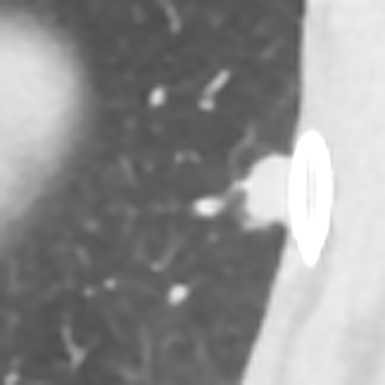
CT of the chest, targeted transverse slice, lung window (level -600, width 1600 HU).
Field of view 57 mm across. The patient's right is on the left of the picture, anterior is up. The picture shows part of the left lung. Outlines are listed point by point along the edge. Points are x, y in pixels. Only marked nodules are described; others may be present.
Description: Solid lung nodule in the left lung, about 1.0 x 0.7 cm. It is larger on the slices below. Outline: 269,157 247,184 247,205 259,222 282,222 289,205 289,160.